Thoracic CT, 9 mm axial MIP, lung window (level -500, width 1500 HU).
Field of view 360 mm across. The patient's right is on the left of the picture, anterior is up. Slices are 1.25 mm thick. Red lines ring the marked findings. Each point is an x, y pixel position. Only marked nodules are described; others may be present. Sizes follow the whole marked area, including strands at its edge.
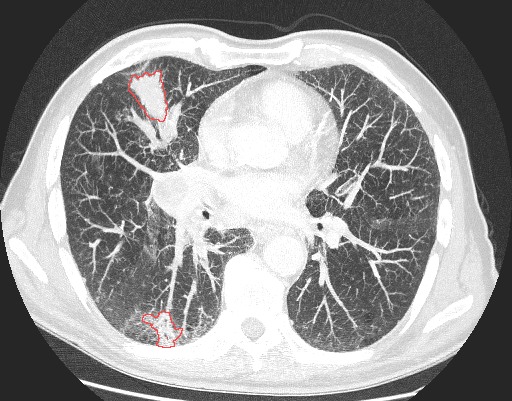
On this image: This projection shows two pulmonary lesions. (1) 37 x 25 mm solid mass in the right lung, anterior, at (148, 89). (2) Solid nodule, 29 x 21 mm, in the mid zone of the right lung, posteriorly, at (163, 324).
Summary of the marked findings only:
Multiple pulmonary lesions in the right lung, up to 37 mm here.